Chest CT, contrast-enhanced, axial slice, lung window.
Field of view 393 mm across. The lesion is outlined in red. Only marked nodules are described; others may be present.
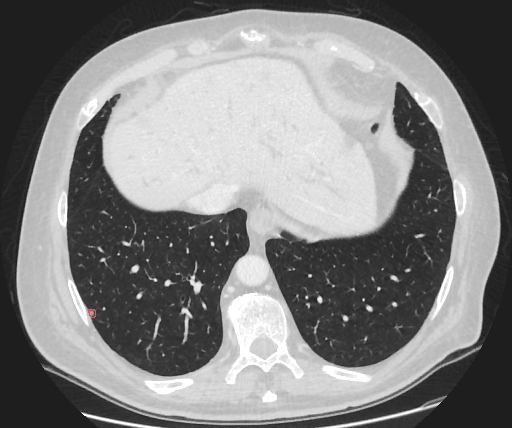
A lung nodule is seen in the right lower zone, posteriorly, in contact with the chest wall pleura; it measures about 6 x 4 mm on this slice.